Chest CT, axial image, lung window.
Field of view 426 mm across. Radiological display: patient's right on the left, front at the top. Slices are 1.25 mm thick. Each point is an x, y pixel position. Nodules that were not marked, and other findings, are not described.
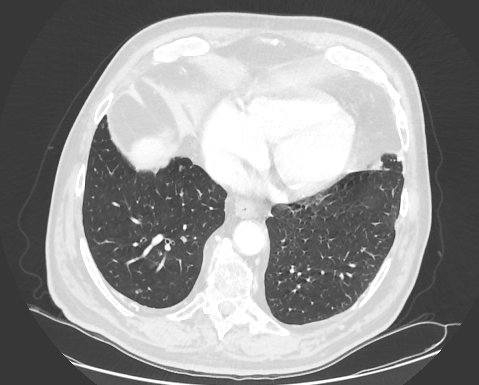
FINDINGS: This slice shows two pulmonary nodules. (1) 0.5 x 0.3 cm nodule in the lower zone of the right lung, posteriorly, at (138, 291). (2) 0.5 x 0.4 cm nodule in the right lower zone, away from the chest wall, at (183, 238).
IMPRESSION: Two pulmonary nodules in the right lung, the largest 0.5 cm on this slice.